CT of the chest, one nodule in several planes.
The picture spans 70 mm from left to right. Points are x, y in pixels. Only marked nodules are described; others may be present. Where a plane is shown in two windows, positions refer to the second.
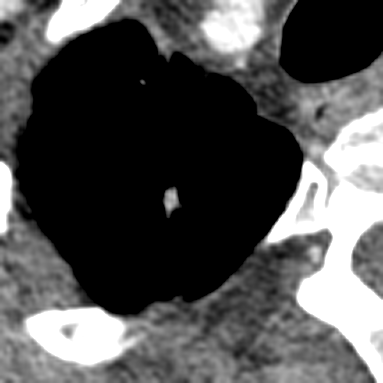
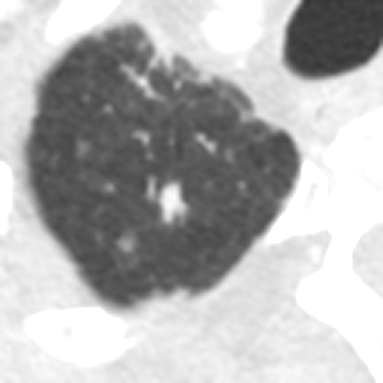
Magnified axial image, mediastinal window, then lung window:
This slice shows two pulmonary nodules. (1) 5 x 3 mm nodule, at (130, 243). (2) 8 x 6 mm solid nodule, at (174, 207).
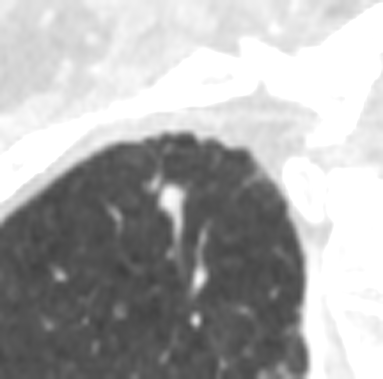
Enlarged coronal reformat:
A solid nodule is seen in the lung; it measures about 6 mm on this plane. Position: (172, 199).
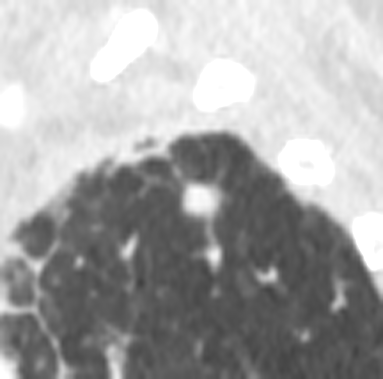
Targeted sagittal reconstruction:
Solid nodule in the lung, about 8 mm. Location on the image: (197, 200).
Summary: Multiple pulmonary nodules.